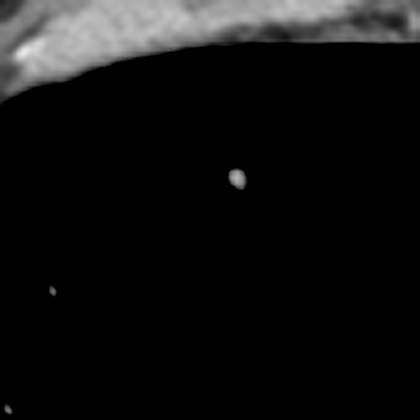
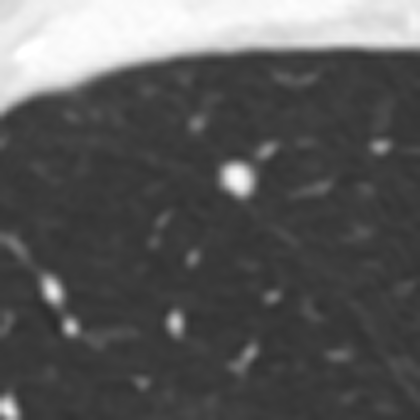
CT of the chest, multiplanar views of a nodule.
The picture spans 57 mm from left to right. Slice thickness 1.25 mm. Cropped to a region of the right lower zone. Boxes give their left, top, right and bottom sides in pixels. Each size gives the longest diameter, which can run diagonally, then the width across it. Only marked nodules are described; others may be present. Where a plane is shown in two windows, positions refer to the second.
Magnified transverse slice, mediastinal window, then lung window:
This slice shows a nodule of about 6 mm in the right lower zone, away from the chest wall. Location on the image: left=222, top=163, right=261, bottom=200.
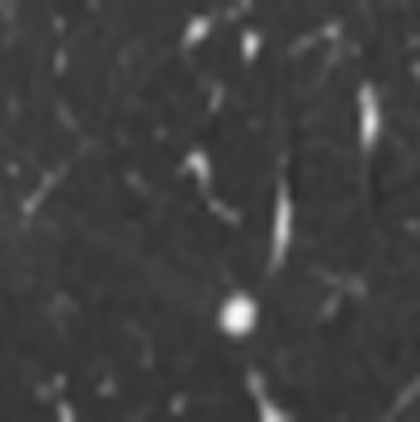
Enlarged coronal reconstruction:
There is a nodule in the right lower lung, measuring about 5 mm. It lies within left=223, top=303, right=260, bottom=329.
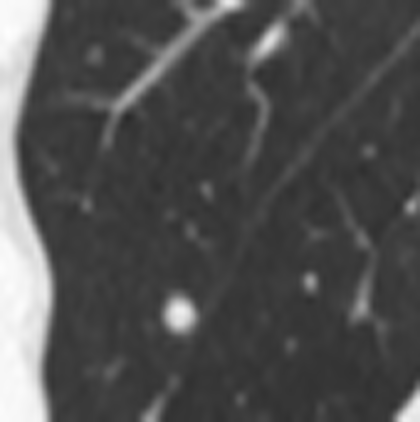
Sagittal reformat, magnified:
Nodule in the lower zone of the right lung, about 5 mm. Its bounding box is left=164, top=303, right=195, bottom=329.
Impression: Nodule in the right lower lung. It measures 6 mm on its widest slice and 4 mm from top to bottom, volume about 62 mm³.